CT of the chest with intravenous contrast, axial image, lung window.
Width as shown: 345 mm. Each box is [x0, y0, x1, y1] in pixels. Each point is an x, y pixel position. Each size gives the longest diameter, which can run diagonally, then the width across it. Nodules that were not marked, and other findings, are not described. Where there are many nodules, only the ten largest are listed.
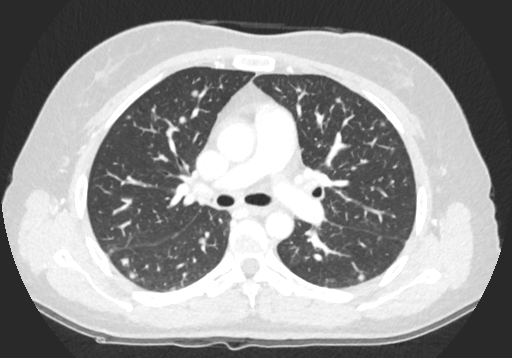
- Findings: 11 nodules are seen on this slice. (1) 0.6 x 0.6 cm pulmonary nodule in the right mid zone, posterior, close to the pleura, within [122, 258, 129, 266]. (2) Pulmonary nodule, 0.5 x 0.4 cm, in the right lung, posteriorly, within [129, 273, 135, 278]. (3) Pulmonary nodule, 0.6 x 0.5 cm, in the right lung, anteriorly, surrounded by aerated lung, within [179, 117, 186, 123]. (4) Solid pulmonary nodule, 0.6 x 0.5 cm, in the right lung, anterior, within [191, 89, 199, 97]. (5) 0.6 x 0.5 cm pulmonary nodule in the right mid zone, posterior, surrounded by aerated lung, within [199, 237, 205, 244]. (6) 0.5 x 0.4 cm pulmonary nodule in the left mid zone, anterior, at (299, 89). (7) Pulmonary nodule, 0.5 x 0.4 cm, in the left lung, anterior, subpleural, within [335, 98, 341, 103]. (8) 0.5 x 0.5 cm pulmonary nodule in the left lung, posterior, within [358, 275, 364, 281]. (9) 0.4 x 0.4 cm pulmonary nodule in the left mid zone, posteriorly, at (380, 238). (10) Pulmonary nodule, 0.4 x 0.4 cm, in the left mid lung, anterior, close to the pleura, at (383, 124).
- Impression: Multiple pulmonary nodules in both lungs, up to 0.6 cm here.